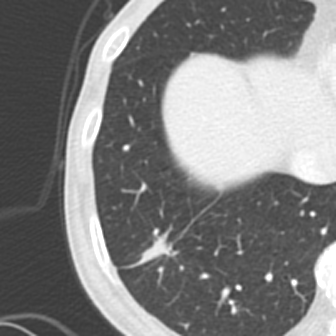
Chest CT, transverse slice, magnified, lung window.
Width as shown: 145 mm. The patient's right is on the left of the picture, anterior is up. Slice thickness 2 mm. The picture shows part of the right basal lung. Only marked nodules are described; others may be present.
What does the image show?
This slice shows a solid nodule of about 1.3 x 0.7 cm in the basal zone of the right lung.